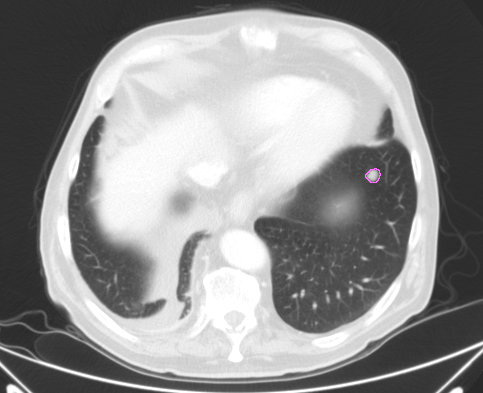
CT of the lungs with intravenous contrast, axial image, lung window.
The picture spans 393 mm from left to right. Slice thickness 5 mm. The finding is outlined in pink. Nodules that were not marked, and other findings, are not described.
FINDINGS: A round lung nodule is seen in the left lower zone, away from the chest wall; it measures about 11 by 10 mm on this slice.
Impression: 11 mm lung nodule in the lower zone of the left lung.